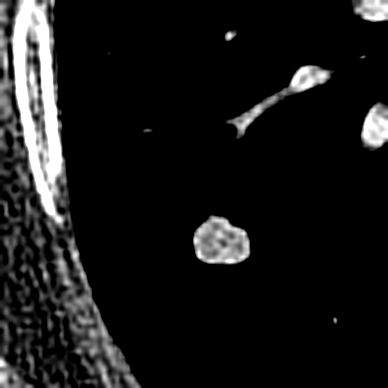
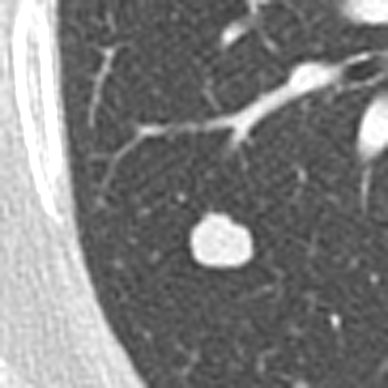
CT of the lungs, axial slice, magnified, mediastinal window, then lung window.
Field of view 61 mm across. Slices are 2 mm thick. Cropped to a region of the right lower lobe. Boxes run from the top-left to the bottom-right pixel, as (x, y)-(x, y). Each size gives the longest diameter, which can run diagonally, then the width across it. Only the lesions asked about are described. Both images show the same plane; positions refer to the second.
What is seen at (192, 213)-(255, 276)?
Round solid nodule in the right lower lobe, surrounded by aerated lung, about 1.1 x 1.0 cm. It is dense throughout, with no ground-glass part.